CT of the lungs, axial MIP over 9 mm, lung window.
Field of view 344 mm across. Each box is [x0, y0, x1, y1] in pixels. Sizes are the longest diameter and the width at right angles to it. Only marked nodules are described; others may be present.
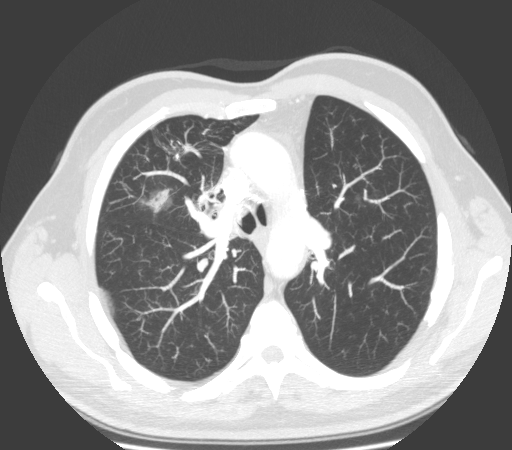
Description: A nodule is seen in the right lung; it measures about 25 by 22 mm on this projection. It lies within [136, 188, 172, 218].
Impression: Nodule in the right lung, 25 mm.